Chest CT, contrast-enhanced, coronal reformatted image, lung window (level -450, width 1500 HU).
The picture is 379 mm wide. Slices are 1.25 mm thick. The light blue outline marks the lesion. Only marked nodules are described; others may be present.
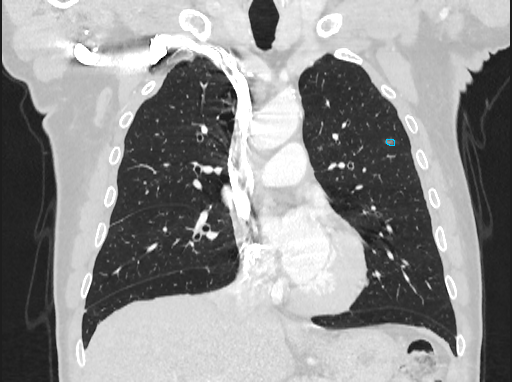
There is a nodule in the left upper lobe, measuring about 6 by 4 mm.